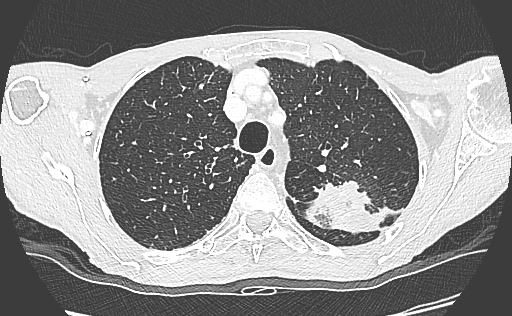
Chest CT, contrast-enhanced, an overview slice, then enlarged views.
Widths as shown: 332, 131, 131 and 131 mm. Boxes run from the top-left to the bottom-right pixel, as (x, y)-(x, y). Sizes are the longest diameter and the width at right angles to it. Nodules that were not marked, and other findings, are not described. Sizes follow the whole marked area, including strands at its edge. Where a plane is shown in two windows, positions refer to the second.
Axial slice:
There is a lobulated or irregular solid mass in the upper zone of the left lung, posterior, against the costal pleura, measuring about 66 x 37 mm. Its bounding box is (304, 180)-(404, 235).
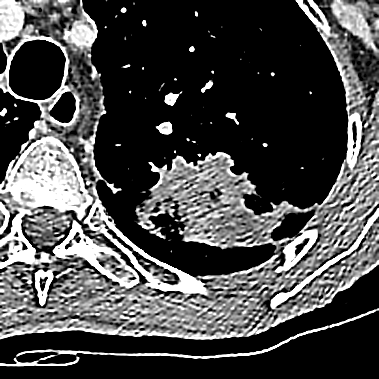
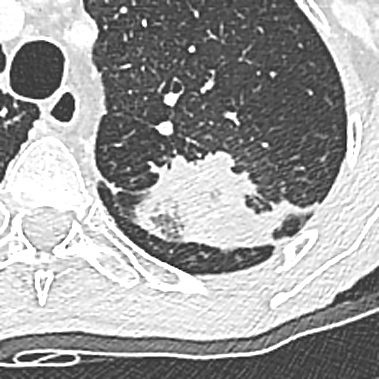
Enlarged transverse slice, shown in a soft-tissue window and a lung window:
It measures about 66 x 37 mm on this slice. A small air space lies inside it, an air bronchogram or a cavity. It lies within (131, 150)-(320, 254).
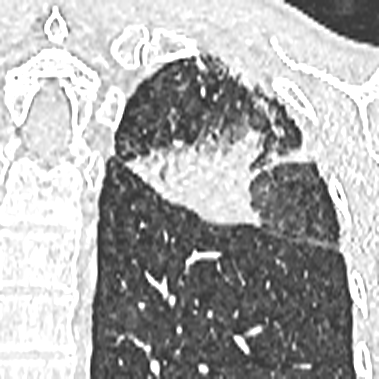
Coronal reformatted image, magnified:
The mass measures about 65 x 36 mm here. Location on the image: (127, 130)-(314, 230).
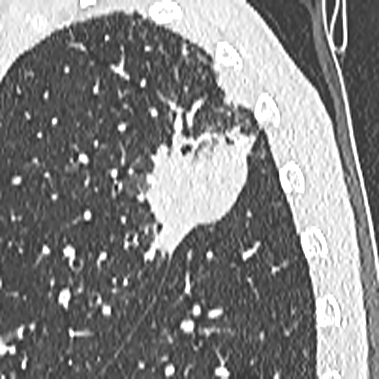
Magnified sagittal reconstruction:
At this level it is about 54 x 34 mm. Its bounding box is (138, 123)-(258, 252).
Summary: Solid mass in the upper zone of the left lung. It has a volume of about 36 mL and a craniocaudal extent of 54 mm.